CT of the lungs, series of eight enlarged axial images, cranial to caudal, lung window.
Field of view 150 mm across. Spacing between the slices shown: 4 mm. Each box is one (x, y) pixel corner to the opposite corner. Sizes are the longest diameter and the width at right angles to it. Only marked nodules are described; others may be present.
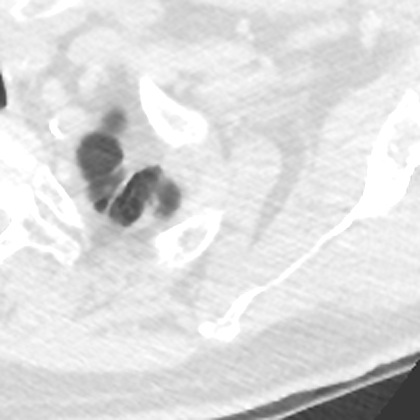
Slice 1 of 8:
This slice shows a solid mass of about 18 x 13 mm in the lung. It is larger on the slices below. Its bounding box is (116, 125) to (157, 174).
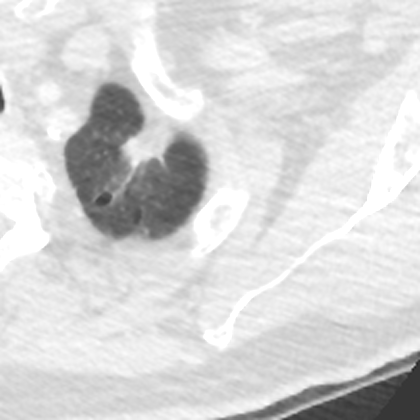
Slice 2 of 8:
About 20 x 14 mm here. It is larger on the slices below. Position: (121, 123) to (174, 167).
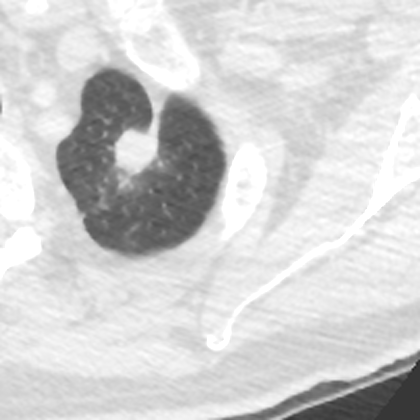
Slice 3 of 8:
About 26 x 16 mm here. Position: (114, 127) to (159, 190).
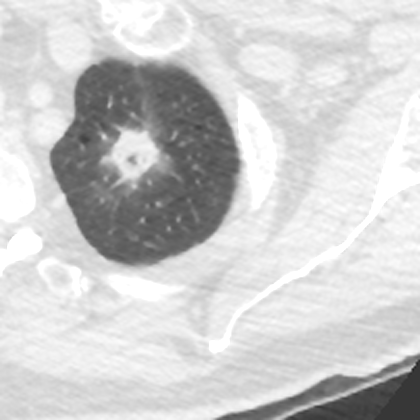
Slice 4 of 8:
It measures about 19 x 17 mm on this slice. Position: (110, 129) to (159, 180).
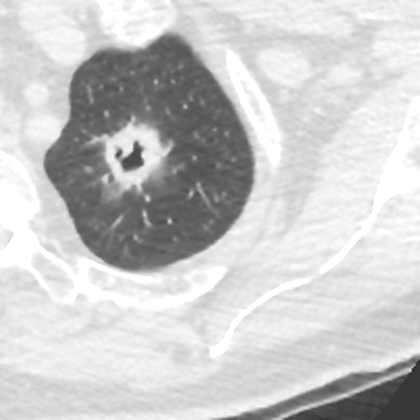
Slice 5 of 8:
It measures about 26 x 22 mm on this slice. Position: (104, 119) to (167, 190).
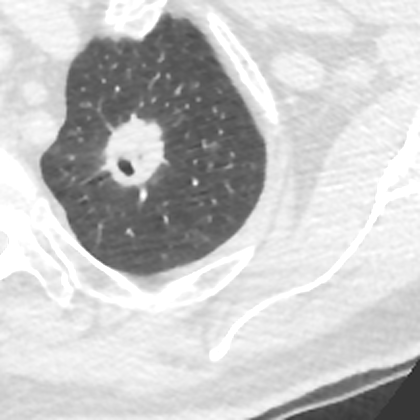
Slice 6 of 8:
At this level it is about 26 x 22 mm. Position: (106, 117) to (165, 186).
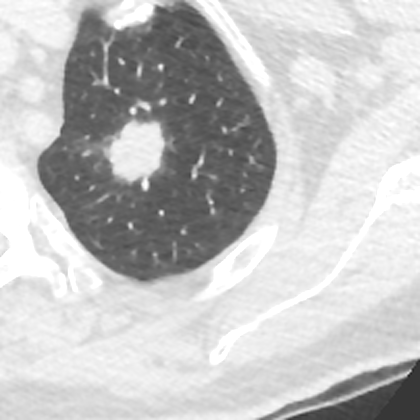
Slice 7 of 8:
At this level it is about 25 x 20 mm. Location on the image: (108, 121) to (165, 182).
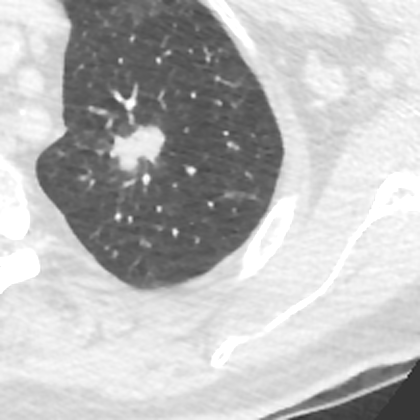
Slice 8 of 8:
At this level it is about 22 x 14 mm. Location on the image: (110, 125) to (167, 172).
IMPRESSION: Solid mass in the lung. It is 26 x 22 mm at its widest and spans 34 mm craniocaudally.